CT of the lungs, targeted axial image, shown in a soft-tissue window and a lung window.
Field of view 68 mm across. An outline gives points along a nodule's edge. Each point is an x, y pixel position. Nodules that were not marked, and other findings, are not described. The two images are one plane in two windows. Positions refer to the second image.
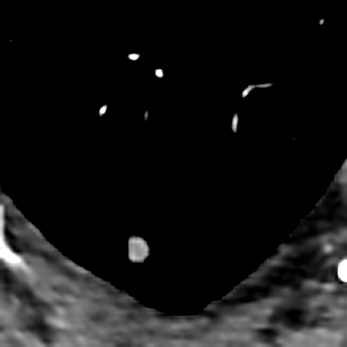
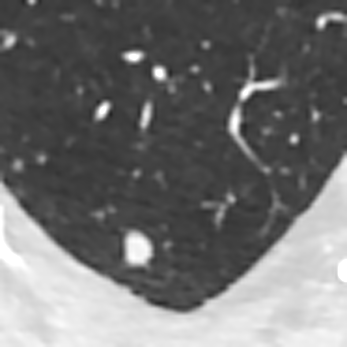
There is a solid nodule in the lung, subpleural, measuring about 8 mm. Its edge follows 135,229 123,238 123,258 131,267 145,268 155,259 156,246.